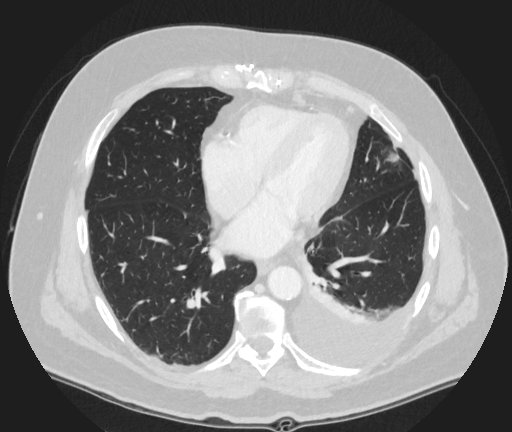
Thoracic CT with intravenous contrast, transverse slice, lung window.
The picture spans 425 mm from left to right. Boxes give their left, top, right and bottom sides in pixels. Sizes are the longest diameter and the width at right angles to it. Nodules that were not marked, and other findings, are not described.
Solid nodule in the left lower zone, anterior, about 11 by 9 mm. This slice passes near its upper edge. Position: left=387, top=152, right=399, bottom=161.